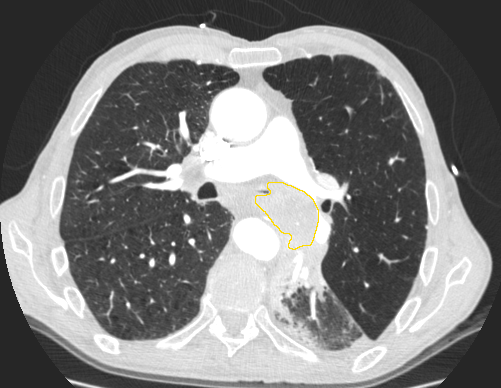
CT of the chest, transverse slice, lung window settings.
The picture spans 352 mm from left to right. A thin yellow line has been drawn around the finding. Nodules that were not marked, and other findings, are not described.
Findings: A solid mass is seen in the left lung; it measures about 52 by 34 mm on this slice.